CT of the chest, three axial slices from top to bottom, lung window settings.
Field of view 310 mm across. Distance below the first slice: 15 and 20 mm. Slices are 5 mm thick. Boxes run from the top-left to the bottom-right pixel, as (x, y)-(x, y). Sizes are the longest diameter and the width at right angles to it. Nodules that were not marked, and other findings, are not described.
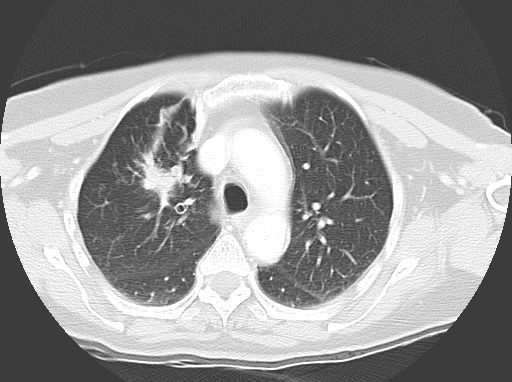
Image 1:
A solid lung mass is seen in the right lung; it measures about 23 by 21 mm on this slice. Its bounding box is (143, 164)-(176, 200).
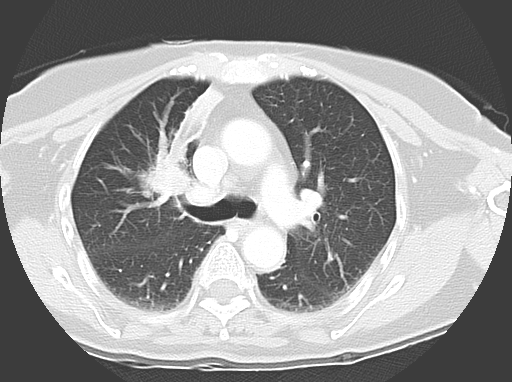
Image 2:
The lung mass measures about 30 by 20 mm here. It lies within (144, 162)-(192, 195).
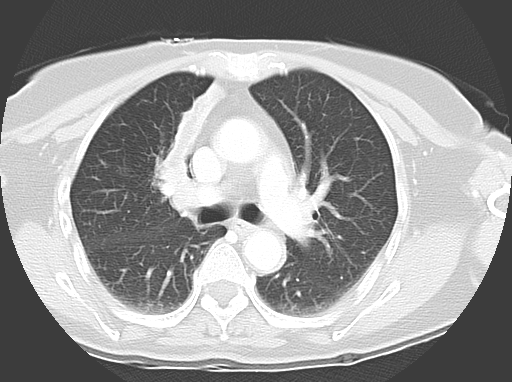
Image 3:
At this level it is about 19 by 17 mm. It lies within (172, 182)-(199, 209).
Summary: Solid lung mass in the right lung, up to 30 mm on these images.